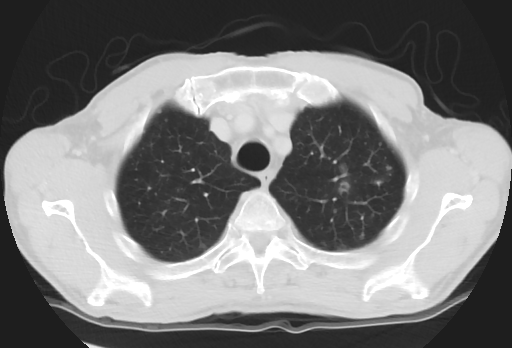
CT of the chest, six axial slices from top to bottom, lung window (level -450, width 1500 HU).
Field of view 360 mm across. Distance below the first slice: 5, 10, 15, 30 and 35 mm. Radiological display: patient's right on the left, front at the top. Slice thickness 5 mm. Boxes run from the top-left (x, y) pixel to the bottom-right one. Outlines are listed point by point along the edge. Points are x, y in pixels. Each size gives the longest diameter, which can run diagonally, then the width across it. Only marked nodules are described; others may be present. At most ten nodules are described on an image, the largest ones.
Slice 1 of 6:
There are six pulmonary nodules on this slice. (1) Nodule, 0.7 x 0.6 cm, in the upper zone of the left lung, away from the chest wall, within (339, 163) to (347, 173). (2) 1.0 x 0.8 cm nodule in the left upper lung, surrounded by aerated lung, within (339, 181) to (351, 195). (3) 0.5 x 0.4 cm nodule in the left upper zone, posterior, at (362, 236). (4) 0.8 x 0.4 cm nodule in the upper zone of the left lung, within (373, 181) to (384, 186). (5) 0.3 x 0.2 cm nodule in the left upper zone, close to the pleura, at (380, 144). (6) Nodule, 0.5 x 0.4 cm, in the left upper zone, at (389, 169).
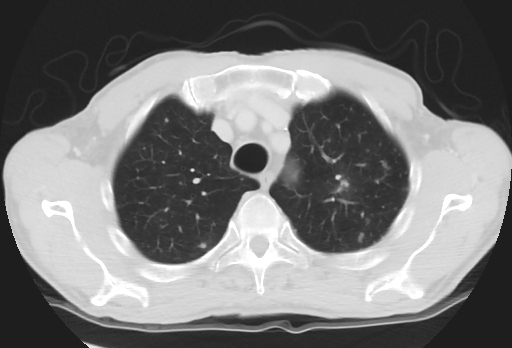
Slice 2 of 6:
Six nodules are seen on this slice. (1) Nodule, 0.5 x 0.4 cm, in the upper zone of the right lung, anterior, within (164, 118) to (170, 122). (2) Nodule, 0.5 x 0.4 cm, in the right upper lung, posteriorly, close to the pleura, within (199, 243) to (206, 248). (3) Nodule, 1.2 x 0.8 cm, in the left upper zone, surrounded by aerated lung, within (337, 179) to (350, 193). (4) Nodule, 0.8 x 0.4 cm, in the left upper lung, posterior, close to the pleura, within (358, 232) to (364, 242). (5) Nodule, 0.5 x 0.3 cm, in the upper zone of the left lung, posteriorly, at (367, 220). (6) Nodule, 0.9 x 0.5 cm, in the upper zone of the left lung, within (381, 161) to (390, 169).
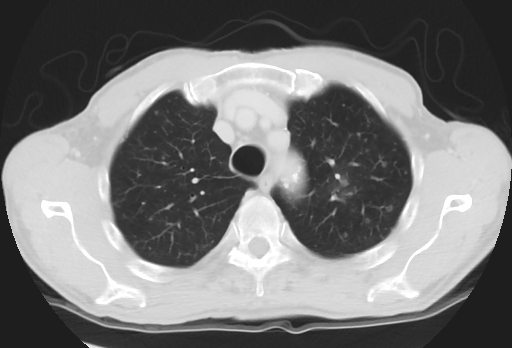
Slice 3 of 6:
There are eight pulmonary nodules on this slice. (1) 0.4 x 0.3 cm nodule in the upper zone of the right lung, anterior, subpleural, at (156, 113). (2) 0.4 x 0.3 cm nodule in the upper zone of the right lung, surrounded by aerated lung, at (163, 157). (3) 0.7 x 0.6 cm nodule in the upper zone of the left lung, within (340, 179) to (348, 188). (4) 0.4 x 0.4 cm nodule in the left upper lung, posteriorly, at (346, 235). (5) Nodule, 0.5 x 0.4 cm, in the left upper zone, posteriorly, at (367, 221). (6) 0.5 x 0.4 cm nodule in the left upper zone, within (381, 162) to (387, 167). (7) 0.5 x 0.4 cm nodule in the left upper lung, within (385, 206) to (391, 211). (8) Nodule, 0.3 x 0.3 cm, in the left upper lung, peripheral, at (405, 172).
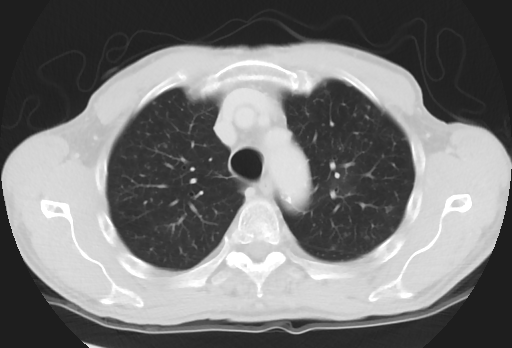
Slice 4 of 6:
Three nodules are seen on this slice. (1) Nodule, 0.4 x 0.3 cm, in the right upper lung, anterior, at (154, 103). (2) 0.5 x 0.4 cm nodule in the left upper lung, posteriorly, within (331, 245) to (337, 250). (3) 0.6 x 0.5 cm nodule in the left upper zone, peripheral, within (386, 207) to (393, 214).
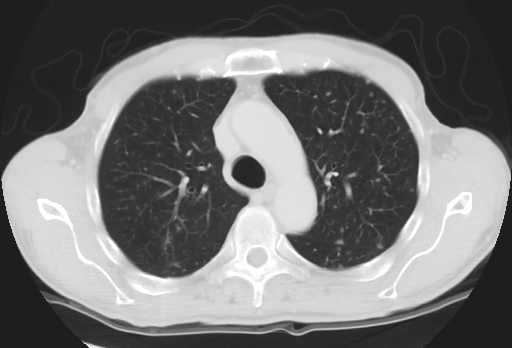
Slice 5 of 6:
This slice shows at least ten nodules. (1) 0.4 x 0.3 cm nodule in the right upper lung, anteriorly, subpleural, at (174, 91). (2) 0.6 x 0.5 cm nodule in the left upper lung, posterior, close to the pleura, within (335, 239) to (343, 245). (3) 0.6 x 0.4 cm cluster of touching nodules or irregular nodule in the left upper zone, posteriorly, close to the pleura, at (338, 254). (4) Cluster of touching nodules or irregular nodule, 0.6 x 0.4 cm, in the upper zone of the left lung, posterior, away from the chest wall, within (341, 226) to (348, 232). (5) 0.9 x 0.5 cm cluster of touching nodules or irregular nodule in the upper zone of the left lung, anterior, away from the chest wall, within (360, 122) to (367, 134). (6) Nodule, 0.5 x 0.4 cm, in the left upper lung, anteriorly, against the costal pleura, at (368, 80). (7) Nodule, 0.5 x 0.3 cm, in the left upper zone, anterior, at (372, 94). (8) Nodule, 0.6 x 0.4 cm, in the upper zone of the left lung, posterior, within (376, 244) to (384, 249). (9) Nodule, 0.4 x 0.3 cm, in the upper zone of the left lung, away from the chest wall, at (384, 187). (10) 0.4 x 0.2 cm nodule in the left upper zone, close to the pleura, at (413, 190).
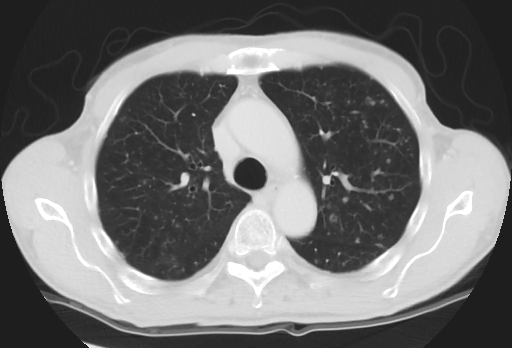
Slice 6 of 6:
This slice shows at least 12 nodules. (1) 0.4 x 0.3 cm nodule in the left upper zone, posterior, against the mediastinum or hilum, at (315, 262). (2) Nodule, 0.7 x 0.6 cm, in the left upper zone, posterior, away from the chest wall, within (329, 214) to (337, 224). (3) Nodule, 0.5 x 0.4 cm, in the upper zone of the left lung, away from the chest wall, within (342, 197) to (349, 202). (4) Nodule, 0.6 x 0.4 cm, in the left upper lung, posteriorly, at (357, 242). (5) 0.9 x 0.6 cm nodule in the left upper lung, anteriorly, within (366, 96) to (377, 106). (6) 0.5 x 0.3 cm nodule in the upper zone of the left lung, posteriorly, within (375, 243) to (382, 247). (7) Nodule, 0.5 x 0.5 cm, in the upper zone of the left lung, posteriorly, peripheral, within (377, 233) to (383, 239). (8) 0.6 x 0.5 cm irregular nodule or cluster of touching nodules in the upper zone of the left lung, anteriorly, subpleural, within (379, 98) to (386, 106). (9) Nodule, 0.7 x 0.4 cm, in the upper zone of the left lung, away from the chest wall, within (388, 192) to (394, 200). (10) 0.9 x 0.4 cm irregular nodule or cluster of touching nodules in the left upper lung, peripheral, outline 410,137 409,136 407,139 405,139 404,142 401,142 401,145 403,145 405,142 408,143.
Conclusion: Multiple pulmonary nodules in both lungs.